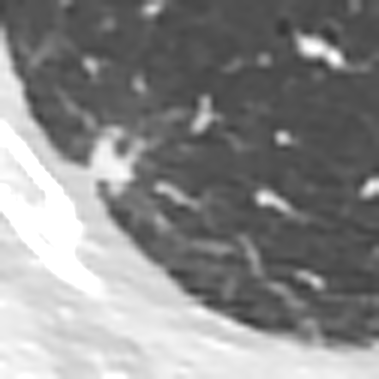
CT of the lungs, series of four enlarged axial images, cranial to caudal, lung window (level -600, width 1500 HU).
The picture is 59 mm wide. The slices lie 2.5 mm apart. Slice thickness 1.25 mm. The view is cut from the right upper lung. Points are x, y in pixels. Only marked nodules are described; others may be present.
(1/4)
There is a solid nodule in the right upper lung, measuring about 7 by 5 mm. It is larger on the slices below. Location on the image: (110, 167).
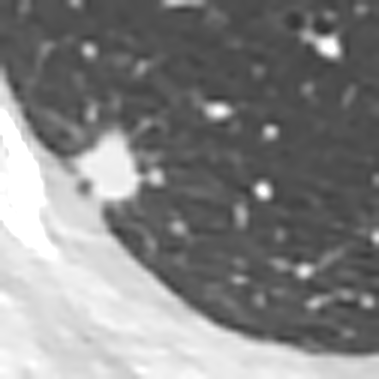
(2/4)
It measures about 11 by 11 mm on this slice.
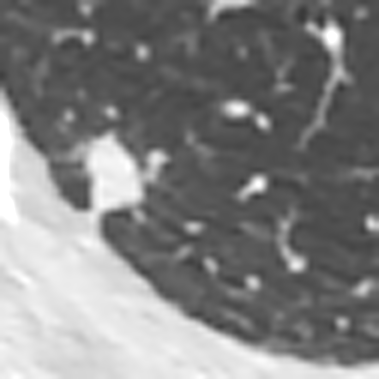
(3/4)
The nodule measures about 12 by 10 mm here. It is dense throughout, with no ground-glass part.
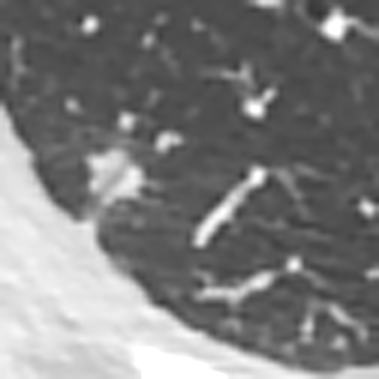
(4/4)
It measures about 10 by 10 mm on this slice. It lies at (119, 180).
IMPRESSION: Solid nodule in the right upper lung. It measures 12 by 10 mm on its widest slice and 9 mm from top to bottom, volume about 600 mm³.